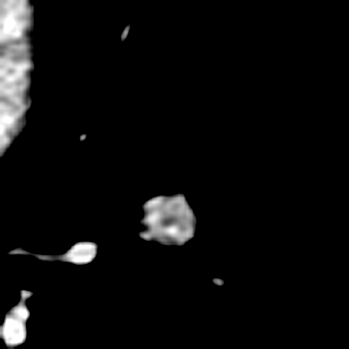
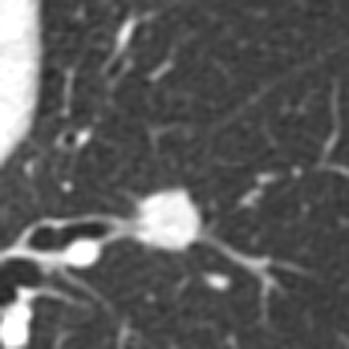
Chest CT, magnified transverse slice, mediastinal window, then lung window.
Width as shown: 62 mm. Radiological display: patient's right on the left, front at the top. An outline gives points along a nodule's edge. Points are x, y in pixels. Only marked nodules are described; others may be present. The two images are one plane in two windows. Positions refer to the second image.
On this image: A solid nodule is seen in the lung, away from the chest wall; it measures about 13 x 12 mm on this slice. It is dense throughout, with no ground-glass part. Outline: 141,201 134,229 138,240 158,251 189,254 202,232 197,204 184,191.
Conclusion: 13 mm solid nodule in the lung.